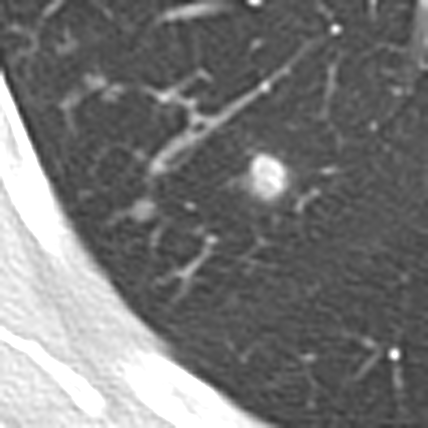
Chest CT, axial slice, magnified, lung window.
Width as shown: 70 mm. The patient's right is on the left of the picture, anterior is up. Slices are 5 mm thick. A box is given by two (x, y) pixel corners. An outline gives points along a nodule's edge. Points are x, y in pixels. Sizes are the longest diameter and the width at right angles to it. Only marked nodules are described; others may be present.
On this image: There are two pulmonary nodules on this slice. (1) 5 mm nodule, within (130, 203)-(157, 224). (2) 8 mm solid nodule, outline (261, 156) (247, 170) (246, 184) (270, 206) (288, 192) (289, 177) (270, 156).
Impression: Multiple pulmonary nodules, up to 8 mm here.